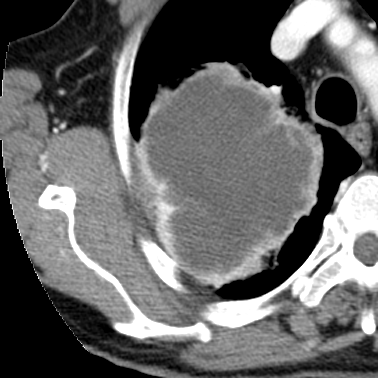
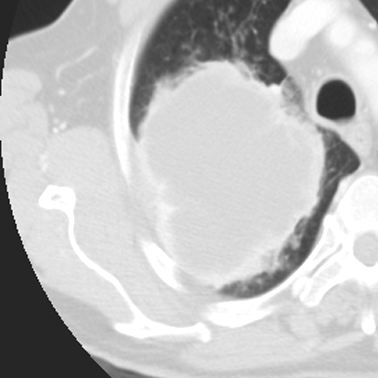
CT of the chest, enlarged axial image, shown in a soft-tissue window and a lung window.
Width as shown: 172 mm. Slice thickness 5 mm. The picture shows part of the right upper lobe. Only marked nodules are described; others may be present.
Description: Solid mass in the right upper lobe, about 10.4 x 8.8 cm. It is of soft-tissue attenuation, about 40 HU.
Conclusion: Solid mass in the right upper lobe, 10.4 cm.